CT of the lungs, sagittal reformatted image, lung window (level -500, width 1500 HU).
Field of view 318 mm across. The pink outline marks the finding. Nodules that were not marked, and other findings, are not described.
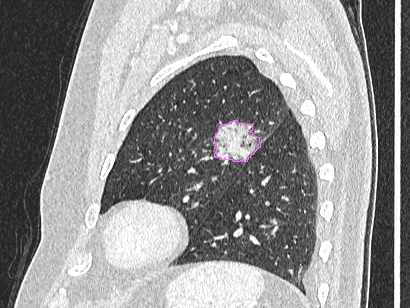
{"findings": "A solid mass is seen in the mid lung; it measures about 36 by 32 mm on this plane."}